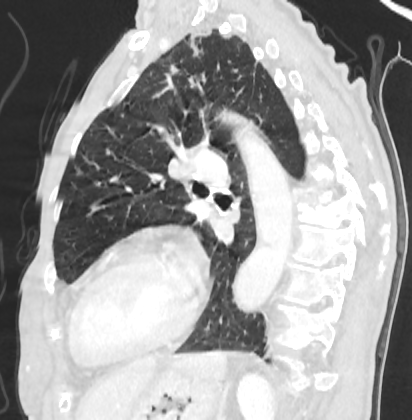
CT of the lungs, contrast-enhanced, sagittal reformatted image, lung window (level -500, width 1500 HU).
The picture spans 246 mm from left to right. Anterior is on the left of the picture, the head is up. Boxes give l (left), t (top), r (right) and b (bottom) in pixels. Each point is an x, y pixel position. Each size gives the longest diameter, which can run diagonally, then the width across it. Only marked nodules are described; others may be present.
Description: This plane shows two pulmonary nodules. (1) 7 mm subsolid nodule in the upper lobe, within l=193, t=46, r=203, b=55. (2) 3 mm nodule in the upper lobe, at (235, 70).
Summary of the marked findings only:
Two pulmonary nodules, the largest 7 mm on this plane.